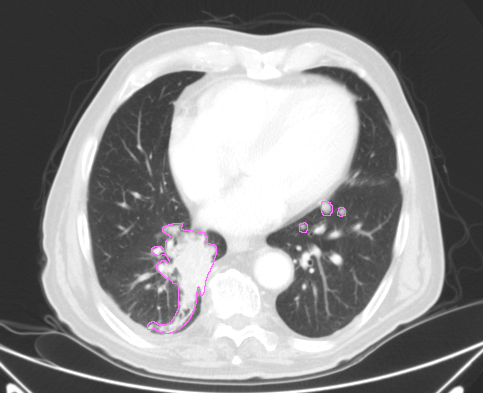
Thoracic CT with intravenous contrast, transverse slice, lung window (level -550, width 1400 HU).
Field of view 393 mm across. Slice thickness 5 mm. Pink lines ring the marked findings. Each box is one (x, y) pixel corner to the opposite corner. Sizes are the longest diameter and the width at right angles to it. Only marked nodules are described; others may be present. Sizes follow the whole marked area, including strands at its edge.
- Findings: This slice shows at least five lesions. (1) 1.1 x 0.7 cm nodule in the right lower zone, surrounded by aerated lung, within (152, 247) to (164, 254). (2) 9.0 x 5.5 cm group of merging nodules or irregular mass in the right lower lobe, posterior, within (148, 224) to (215, 332). (3) 0.7 x 0.6 cm nodule in the left lower zone, within (300, 223) to (306, 231). (4) 1.1 x 0.9 cm nodule in the lower zone of the left lung, within (322, 202) to (331, 214). (5) Nodule, 0.6 x 0.6 cm, in the left lower lung, away from the chest wall, within (338, 208) to (344, 215).
- Impression: Multiple pulmonary lesions in both lungs, up to 9.0 cm here.